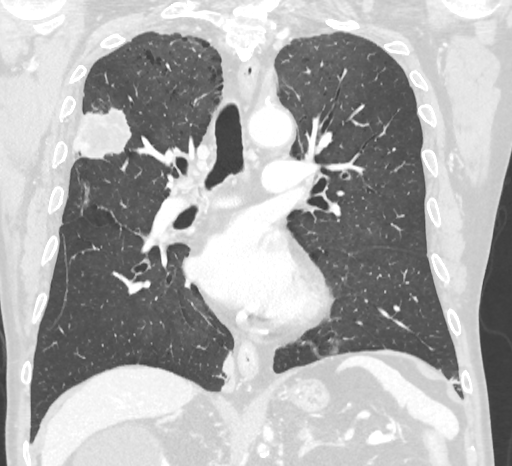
CT of the chest, contrast-enhanced, coronal reconstruction, lung window.
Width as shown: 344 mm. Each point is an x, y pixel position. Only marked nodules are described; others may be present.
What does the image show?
There is a solid mass in the right upper lobe, measuring about 4.5 x 3.6 cm.
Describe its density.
It is of uniform soft-tissue density and hides the vessels within it.
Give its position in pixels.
It lies at (99, 134).